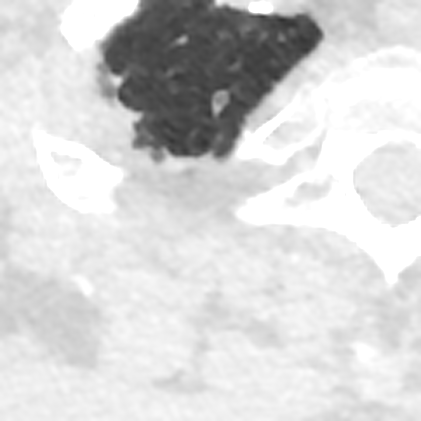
Thoracic CT, series of three magnified axial images, cranial to caudal, lung window (level -550, width 1400 HU).
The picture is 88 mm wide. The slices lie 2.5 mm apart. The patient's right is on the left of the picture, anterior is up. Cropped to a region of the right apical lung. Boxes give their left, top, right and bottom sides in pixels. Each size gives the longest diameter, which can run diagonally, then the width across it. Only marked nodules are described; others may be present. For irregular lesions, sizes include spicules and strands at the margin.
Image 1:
At least four nodules are seen on this slice. (1) Nodule, 3 mm, in the right lung, abutting the pleura, within left=112, top=77, right=124, bottom=88. (2) Cluster of touching nodules or irregular nodule, 10 by 6 mm, in the right apical zone, within left=109, top=98, right=145, bottom=138. (3) 4 mm solid lesion in the apical zone of the right lung, within left=136, top=146, right=152, bottom=161. (4) 4 mm nodule in the right lung, within left=164, top=151, right=180, bottom=169.
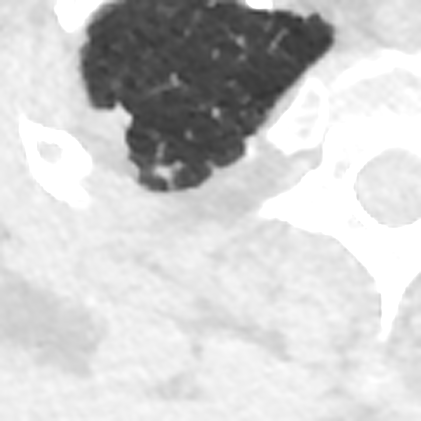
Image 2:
This slice shows at least two nodules. (1) 16 by 8 mm cluster of touching nodules or irregular nodule in the right apical zone, against the costal pleura, within left=97, top=111, right=138, bottom=178. (2) Nodule, 4 by 2 mm, in the right lung, within left=154, top=167, right=173, bottom=176.
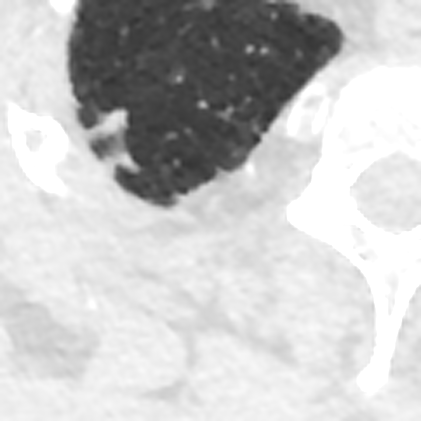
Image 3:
At least two nodules are seen on this slice. (1) 10 by 6 mm solid lesion in the apical zone of the right lung, within left=87, top=111, right=128, bottom=145. (2) Irregular nodule or cluster of touching nodules, 7 by 4 mm, in the right apical zone, within left=104, top=153, right=135, bottom=171.
IMPRESSION: Multiple pulmonary nodules in the right lung.